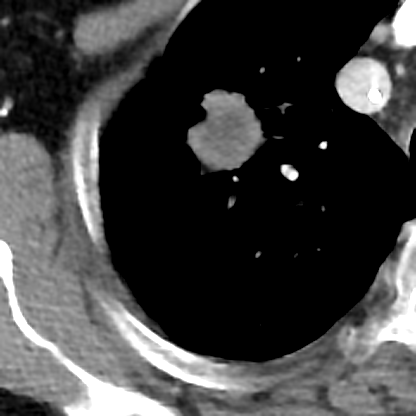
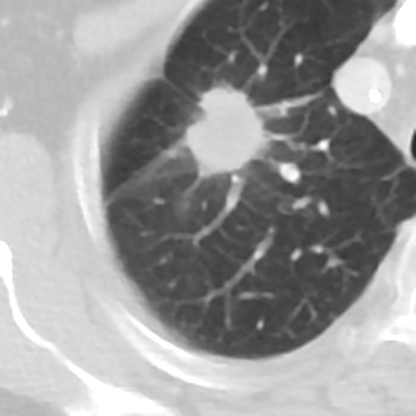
Chest CT, enlarged transverse slice, mediastinal window, then lung window.
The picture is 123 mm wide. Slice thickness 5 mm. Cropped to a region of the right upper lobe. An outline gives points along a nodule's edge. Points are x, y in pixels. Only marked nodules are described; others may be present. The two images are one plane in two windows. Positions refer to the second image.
Findings: There is a solid pulmonary nodule in the right upper lobe, measuring about 25 x 22 mm. It is of uniform soft-tissue density and hides the vessels within it. On the soft-tissue window it remains visible, about 40 HU. Its edge follows 213,90 205,93 201,102 207,117 188,129 188,143 210,170 238,168 263,143 260,121 241,93.
IMPRESSION: 25 mm solid pulmonary nodule in the right upper lobe.